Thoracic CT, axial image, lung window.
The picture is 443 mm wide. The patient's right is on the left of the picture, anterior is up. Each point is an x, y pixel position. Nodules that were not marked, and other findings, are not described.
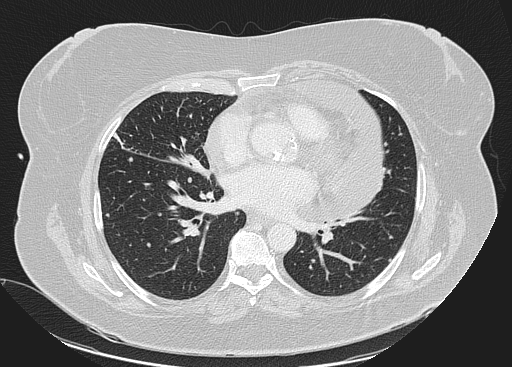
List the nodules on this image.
Four nodules are seen on this slice. (1) Nodule, 0.4 x 0.3 cm, in the right lung, at (238, 213). (2) Nodule, 0.5 x 0.5 cm, in the left lung, posteriorly, surrounded by aerated lung, at (313, 261). (3) Nodule, 0.4 x 0.3 cm, in the left lung, anterior, at (386, 144). (4) 0.5 x 0.3 cm nodule in the left lung, posteriorly, against the costal pleura, at (390, 260).